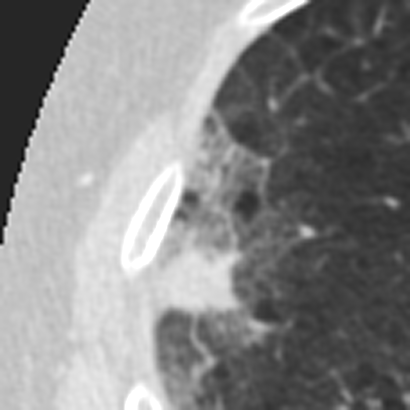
CT of the chest, three magnified axial slices from top to bottom, lung window settings.
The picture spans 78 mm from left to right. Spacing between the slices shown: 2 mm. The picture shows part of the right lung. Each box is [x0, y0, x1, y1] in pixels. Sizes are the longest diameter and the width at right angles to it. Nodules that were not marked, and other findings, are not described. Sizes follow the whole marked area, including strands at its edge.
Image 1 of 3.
A lobulated or irregular solid nodule is seen in the right lung, against the costal pleura; it measures about 17 x 14 mm on this slice. Position: [158, 243, 233, 308].
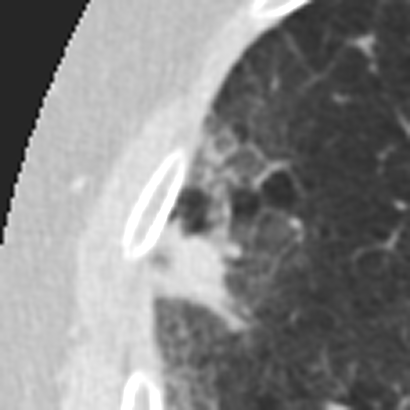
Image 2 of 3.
There is a solid nodule in the right lung, against the costal pleura, measuring about 17 x 14 mm. It is dense throughout, with no ground-glass part. Its bounding box is [155, 228, 222, 307].
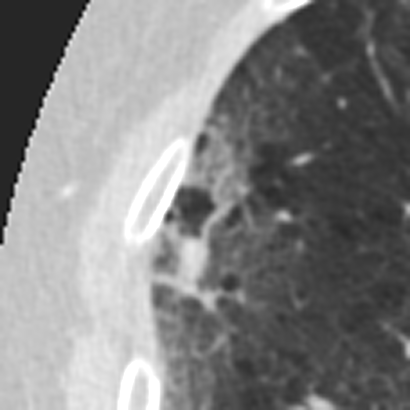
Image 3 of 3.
There is a solid nodule in the right lung, measuring about 10 x 6 mm. It lies within [173, 241, 206, 290].
IMPRESSION: Solid nodule in the right lung, up to 17 mm on these images.